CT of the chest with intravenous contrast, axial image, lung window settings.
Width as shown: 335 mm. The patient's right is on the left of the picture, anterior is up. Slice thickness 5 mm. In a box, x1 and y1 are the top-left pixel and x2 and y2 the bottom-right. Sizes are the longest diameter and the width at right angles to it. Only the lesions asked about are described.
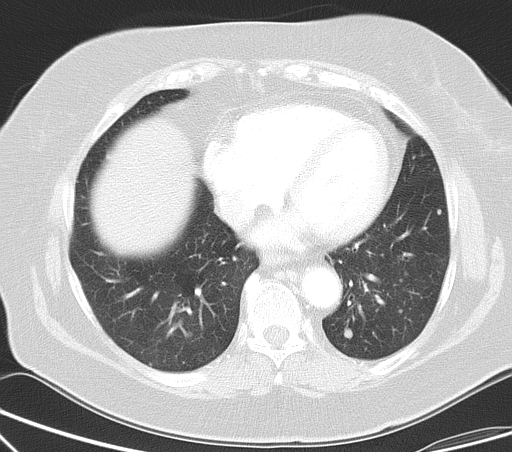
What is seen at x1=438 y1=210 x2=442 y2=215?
Lung nodule in the left lower zone, subpleural, about 4 mm. Distance to the pleura is about 3 mm.
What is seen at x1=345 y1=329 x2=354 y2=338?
Lung nodule in the lower zone of the left lung, posterior, about 7 mm.
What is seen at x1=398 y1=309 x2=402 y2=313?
Lung nodule in the left lower zone, posteriorly, away from the chest wall, about 3 mm.